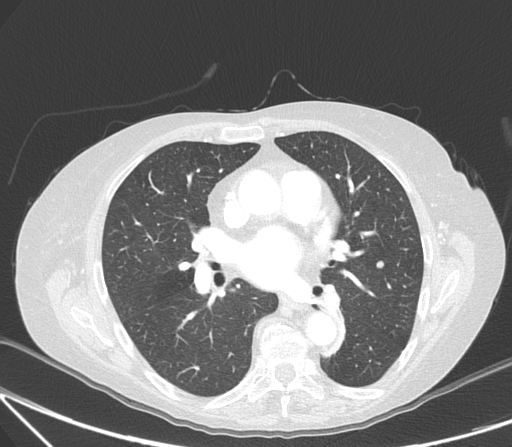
CT of the chest with intravenous contrast, whole-chest slice followed by magnified views.
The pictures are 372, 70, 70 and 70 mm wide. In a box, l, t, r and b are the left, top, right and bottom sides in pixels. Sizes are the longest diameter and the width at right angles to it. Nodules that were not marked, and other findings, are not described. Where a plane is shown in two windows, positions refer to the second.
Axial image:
There is a lung nodule in the left mid lung, surrounded by aerated lung, measuring about 7 mm. Position: l=377, t=260, r=384, b=269.
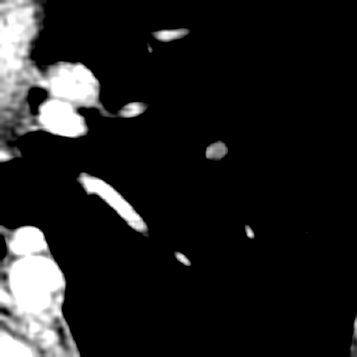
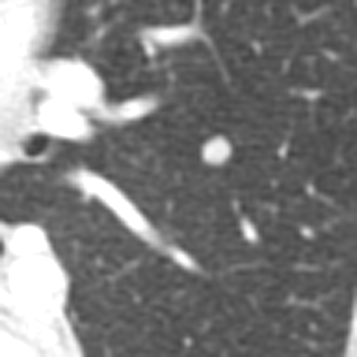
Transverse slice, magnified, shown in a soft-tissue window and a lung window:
There is a lung nodule in the left mid zone, surrounded by aerated lung, measuring about 7 mm. Its bounding box is l=205, t=135, r=233, b=170.
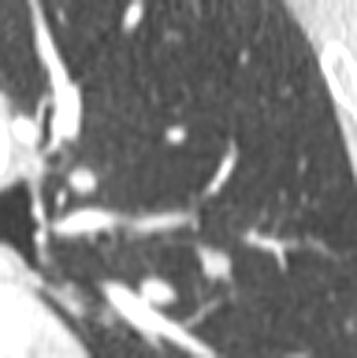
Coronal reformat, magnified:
A lung nodule is seen in the left mid lung; it measures about 7 mm on this plane. Position: l=204, t=251, r=234, b=275.
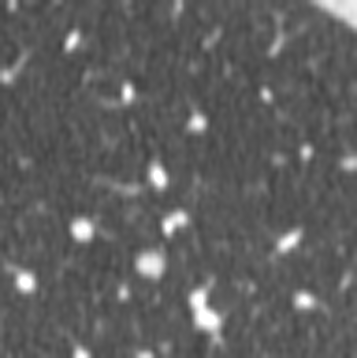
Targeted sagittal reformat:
There is a lung nodule in the mid zone of the left lung, measuring about 7 x 5 mm. It lies within l=135, t=251, r=169, b=275.
IMPRESSION: Lung nodule in the mid zone of the left lung. It measures 7 mm on its widest slice and 5 mm from top to bottom, volume about 140 mm³.